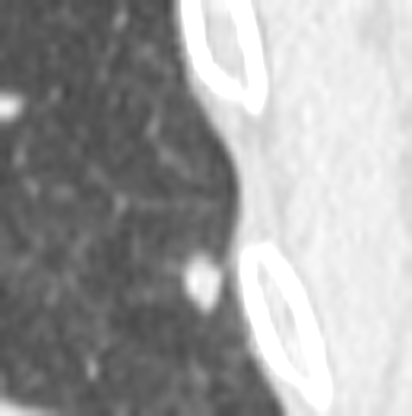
Thoracic CT, coronal reconstruction, magnified, lung window (level -600, width 1500 HU).
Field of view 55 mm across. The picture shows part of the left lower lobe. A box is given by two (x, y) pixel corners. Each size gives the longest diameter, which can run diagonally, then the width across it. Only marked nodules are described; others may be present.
FINDINGS: An oval solid nodule is seen in the left lower lobe; it measures about 8 by 5 mm on this plane. It is of uniform soft-tissue density and hides the vessels within it. Its bounding box is (188, 253)-(225, 308).
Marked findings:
Left lower lobe: solid nodule, mean diameter 6 mm.